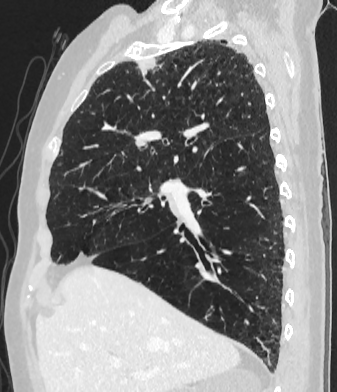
Chest CT, contrast-enhanced, sagittal reconstruction, lung window (level -450, width 1500 HU).
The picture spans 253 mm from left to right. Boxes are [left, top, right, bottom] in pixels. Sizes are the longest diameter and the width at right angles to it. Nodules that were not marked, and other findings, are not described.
This plane shows a lesion of about 1.5 x 1.3 cm in the apical lung, anteriorly. Its bounding box is [137, 58, 155, 74].